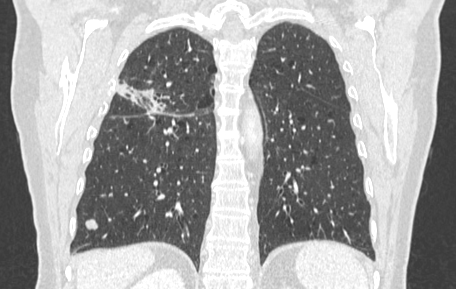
CT of the chest with intravenous contrast, coronal reformat, lung window (level -600, width 1600 HU).
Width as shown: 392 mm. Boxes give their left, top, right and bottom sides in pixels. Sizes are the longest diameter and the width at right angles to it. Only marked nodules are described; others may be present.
FINDINGS: There is a solid nodule in the right lower lobe, measuring about 0.9 x 0.8 cm. It lies within left=87, top=219, right=97, bottom=227.
IMPRESSION: Solid nodule in the right lower lobe, 0.8 cm in average diameter.